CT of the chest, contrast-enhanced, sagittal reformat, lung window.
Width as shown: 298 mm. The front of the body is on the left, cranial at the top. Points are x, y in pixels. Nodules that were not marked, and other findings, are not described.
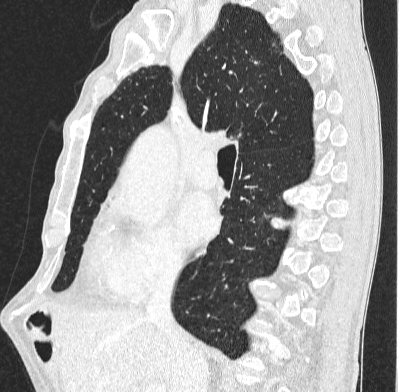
Nodule in the lung, about 0.4 x 0.4 cm. Position: (256, 62).